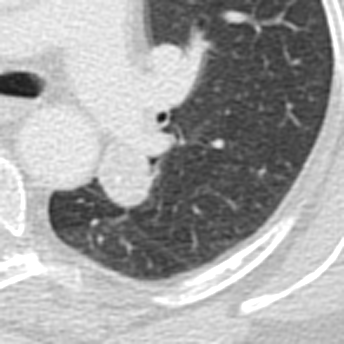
Chest CT, magnified axial slice, lung window.
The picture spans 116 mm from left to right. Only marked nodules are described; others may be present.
- Findings: Solid nodule in the lung, about 23 x 19 mm.